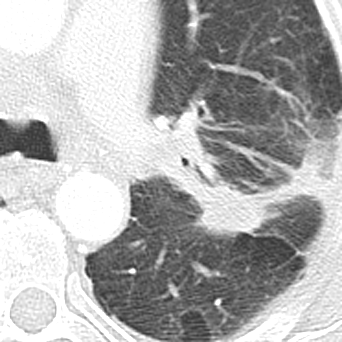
CT of the lungs, axial slice, magnified, lung window (level -600, width 1600 HU).
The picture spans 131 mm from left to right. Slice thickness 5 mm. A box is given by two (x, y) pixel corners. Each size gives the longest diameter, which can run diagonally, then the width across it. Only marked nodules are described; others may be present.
{"findings": "A solid mass is seen in the lung; it measures about 35 by 19 mm on this slice.", "appearance": "It is dense throughout, with no ground-glass part.", "position": "It lies within (182, 174)-(266, 234)."}